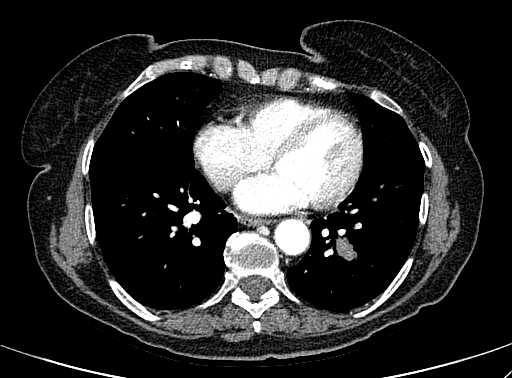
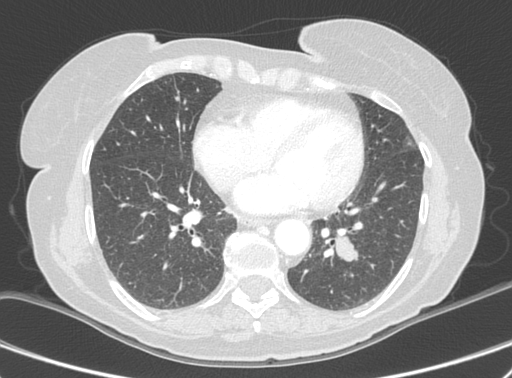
CT of the lungs with intravenous contrast, axial slice, mediastinal window, then lung window.
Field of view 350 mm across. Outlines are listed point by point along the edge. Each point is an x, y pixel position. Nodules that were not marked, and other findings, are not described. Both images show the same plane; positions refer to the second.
- Findings: A solid lung nodule is seen in the left lung, posteriorly, away from the chest wall; it measures about 2.0 x 1.3 cm on this slice.
- Appearance: It is of uniform soft-tissue density and hides the vessels within it. It is of soft-tissue attenuation, about 50 HU.
- Position: Its edge follows (339, 236) (336, 240) (337, 254) (350, 262) (356, 260) (358, 253) (354, 250) (354, 245) (348, 240) (347, 237) (343, 238).
- Impression: 2.0 cm solid lung nodule in the left lung.